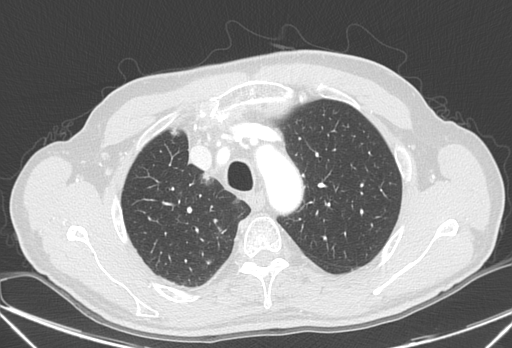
CT of the lungs, contrast-enhanced, series of four axial images, cranial to caudal, lung window.
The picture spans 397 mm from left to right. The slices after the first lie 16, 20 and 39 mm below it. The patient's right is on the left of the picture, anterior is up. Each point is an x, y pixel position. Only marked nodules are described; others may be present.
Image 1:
No nodule is marked on this slice.
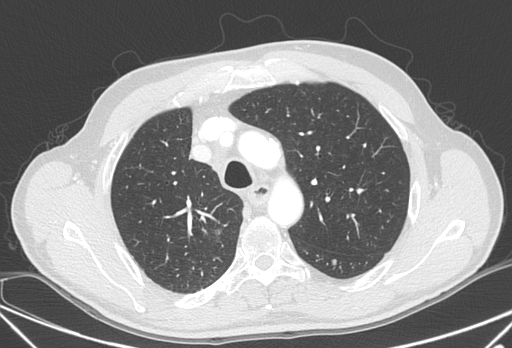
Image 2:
A solid nodule is seen in the upper zone of the left lung, posteriorly; it measures about 0.4 x 0.3 cm on this slice. This slice passes near its upper edge. Position: (335, 262).
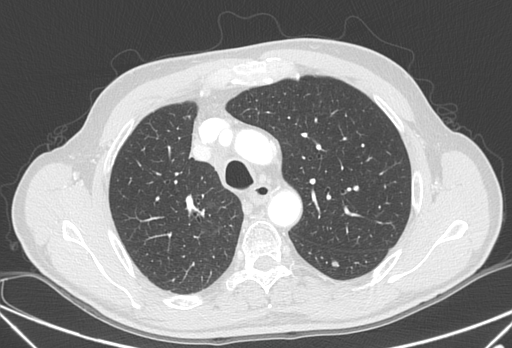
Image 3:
About 0.4 x 0.3 cm here. This slice passes near its lower edge. Location on the image: (335, 264).
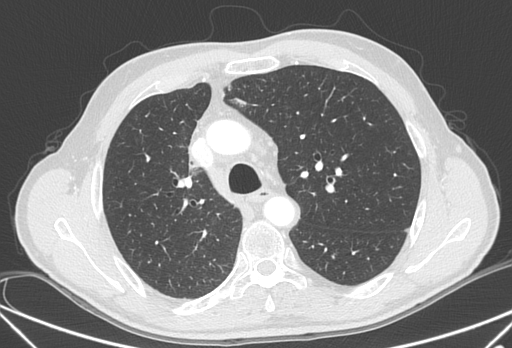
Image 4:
No nodule is recorded at this level.
Summary: Nodule in the left upper zone, up to 0.4 cm on these images.